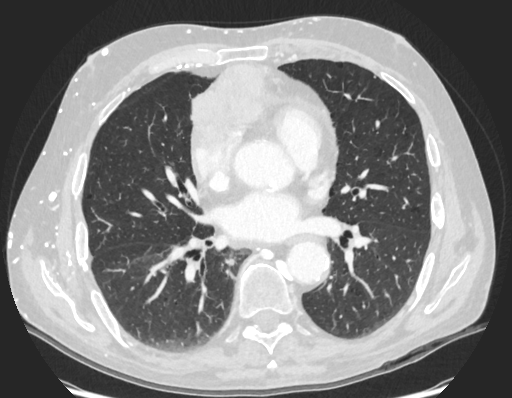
CT of the chest, axial image, lung window settings.
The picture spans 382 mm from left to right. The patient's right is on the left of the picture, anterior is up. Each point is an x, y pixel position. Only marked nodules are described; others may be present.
This slice shows a solid nodule of about 0.6 x 0.5 cm in the right lung. Location on the image: (232, 262).